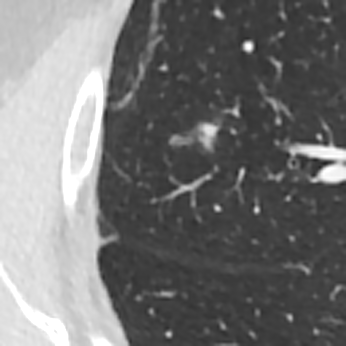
CT of the lungs, magnified axial image, lung window.
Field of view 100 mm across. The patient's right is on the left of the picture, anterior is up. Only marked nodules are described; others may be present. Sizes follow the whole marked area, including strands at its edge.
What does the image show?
There is a nodule in the lung, surrounded by aerated lung, measuring about 1.5 x 1.0 cm.